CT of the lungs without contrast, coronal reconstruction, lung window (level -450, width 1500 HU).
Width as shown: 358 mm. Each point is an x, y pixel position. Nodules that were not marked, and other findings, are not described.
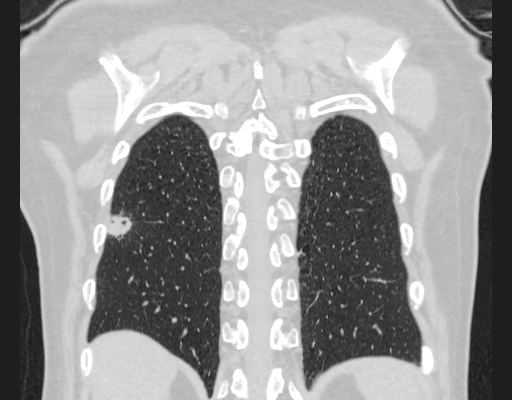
Solid lung nodule in the right lung, about 18 by 16 mm. It is of uniform soft-tissue density and hides the vessels within it. Location on the image: (119, 225).